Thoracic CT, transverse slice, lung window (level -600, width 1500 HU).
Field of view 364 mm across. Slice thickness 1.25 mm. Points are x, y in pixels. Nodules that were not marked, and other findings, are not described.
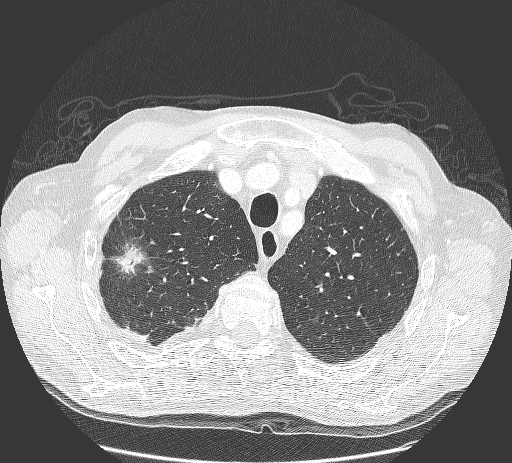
{"findings": "This slice shows a nodule of about 21 x 18 mm in the right upper lobe, peripheral.", "position": "(132, 257)."}